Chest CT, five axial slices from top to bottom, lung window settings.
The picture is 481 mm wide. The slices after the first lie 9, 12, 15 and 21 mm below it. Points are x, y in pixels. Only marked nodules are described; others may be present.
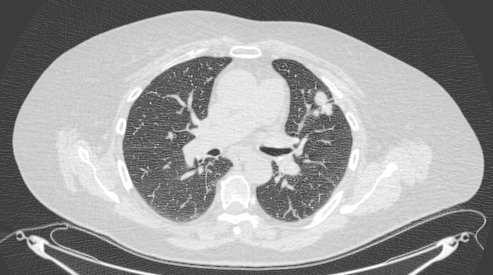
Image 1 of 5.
This slice shows a solid mass of about 27 x 22 mm in the left lung, anteriorly. Position: (321, 99).
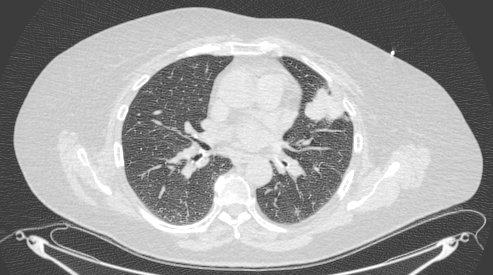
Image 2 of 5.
It measures about 46 x 44 mm on this slice. This is its widest level. It is of uniform soft-tissue density and hides the vessels within it. It lies at (327, 104).
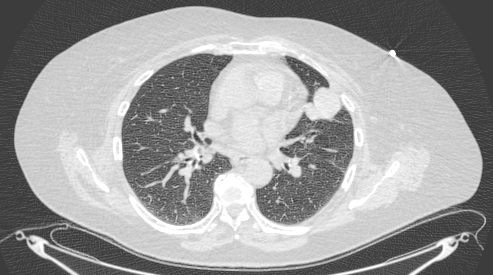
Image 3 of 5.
About 39 x 36 mm here. It lies at (326, 103).
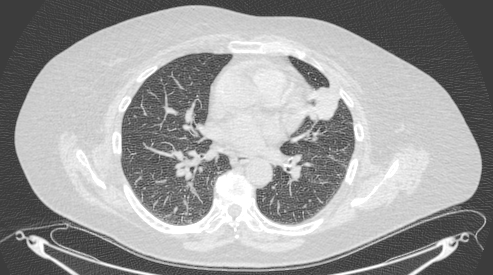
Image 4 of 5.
It measures about 43 x 29 mm on this slice. Position: (326, 100).
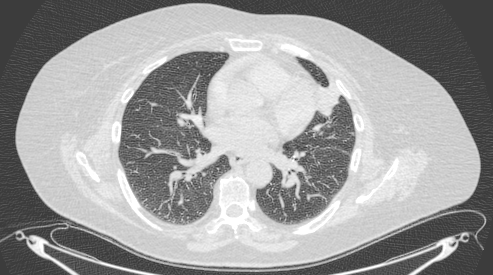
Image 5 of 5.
The mass measures about 39 x 24 mm here. Position: (328, 97).
Conclusion: Solid mass in the left lung, up to 46 mm on these images.